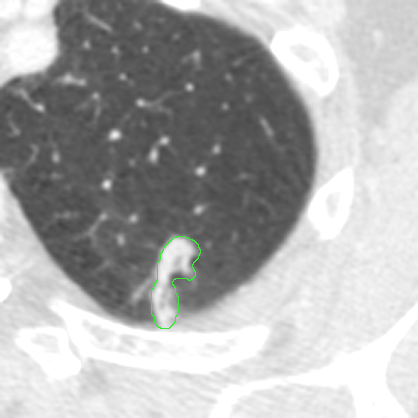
Thoracic CT, transverse slice, magnified, lung window.
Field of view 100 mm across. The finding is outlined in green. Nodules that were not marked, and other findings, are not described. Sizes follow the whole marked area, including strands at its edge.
Description: A solid nodule is seen in the lung, abutting the pleura; it measures about 2.2 x 0.9 cm on this slice.